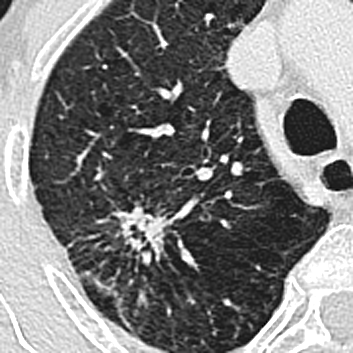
Thoracic CT, seven enlarged axial slices from top to bottom, lung window (level -450, width 1500 HU).
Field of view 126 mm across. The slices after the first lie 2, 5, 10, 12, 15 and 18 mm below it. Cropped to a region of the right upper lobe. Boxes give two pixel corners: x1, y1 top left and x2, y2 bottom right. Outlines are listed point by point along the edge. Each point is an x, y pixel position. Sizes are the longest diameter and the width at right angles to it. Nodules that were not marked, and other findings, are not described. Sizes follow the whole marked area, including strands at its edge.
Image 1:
Solid nodule in the right upper lobe, about 23 x 16 mm. It lies within x1=114 y1=207 x2=172 y2=259.
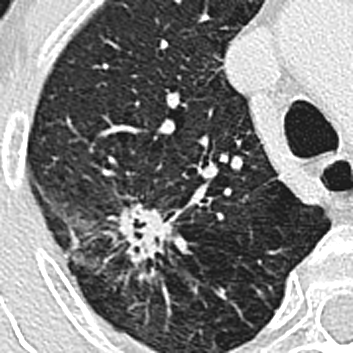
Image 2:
The nodule measures about 21 x 19 mm here. Outline: 139,204 120,218 120,228 132,243 127,252 133,261 162,251 161,241 171,230 154,209 143,211.
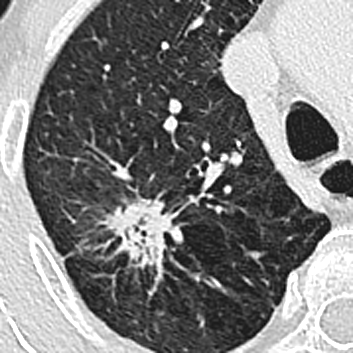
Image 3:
It measures about 30 x 27 mm on this slice. It lies within x1=102 y1=199 x2=182 y2=282.
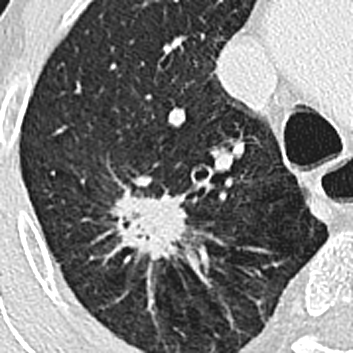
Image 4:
About 28 x 28 mm here. Outline: 126,190 115,207 124,244 149,252 152,259 174,253 169,241 184,230 186,215 178,206 184,194 136,199.
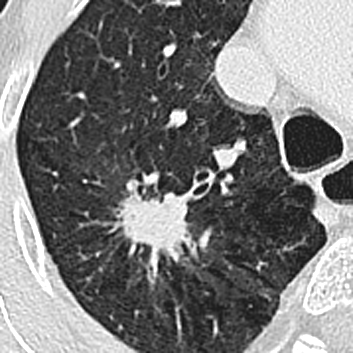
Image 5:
At this level it is about 29 x 26 mm. Its edge follows 131,195 118,215 124,216 126,235 149,243 152,251 165,248 176,261 173,247 186,231 187,197 169,193 160,203.
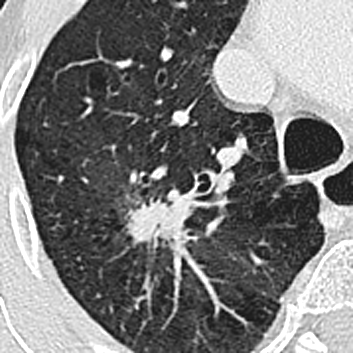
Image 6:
It measures about 17 x 14 mm on this slice. Outline: 166,205 156,201 149,203 132,218 132,231 138,241 147,241 157,229 165,238 172,234 176,215.
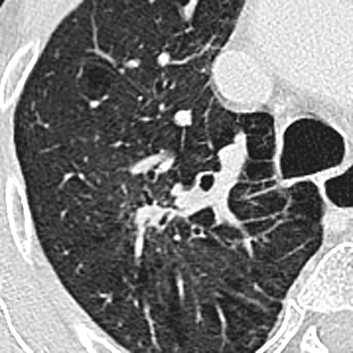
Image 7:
It measures about 10 x 6 mm on this slice. Its edge follows 156,207 145,207 138,212 138,227 141,230 159,211.
IMPRESSION: Solid nodule in the right upper lobe, up to 30 mm on these images.